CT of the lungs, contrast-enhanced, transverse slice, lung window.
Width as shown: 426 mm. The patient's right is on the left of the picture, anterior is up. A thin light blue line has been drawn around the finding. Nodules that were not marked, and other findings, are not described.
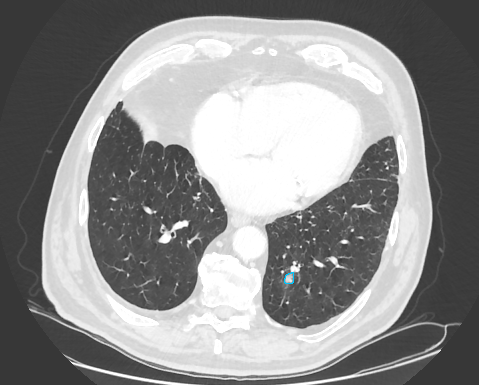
An oval solid nodule is seen in the left lower zone, posteriorly, surrounded by aerated lung; it measures about 0.9 x 0.7 cm on this slice.